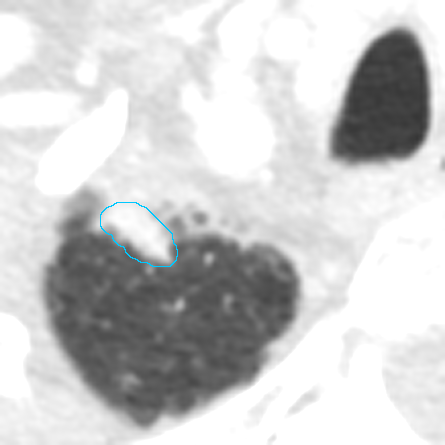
Thoracic CT, targeted axial slice, lung window settings.
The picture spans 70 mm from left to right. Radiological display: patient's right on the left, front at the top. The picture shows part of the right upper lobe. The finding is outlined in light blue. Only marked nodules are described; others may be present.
On this image: This slice shows a solid nodule of about 13 x 7 mm in the right upper lobe, abutting the pleura.
Impression: 13 mm solid nodule in the right upper lobe.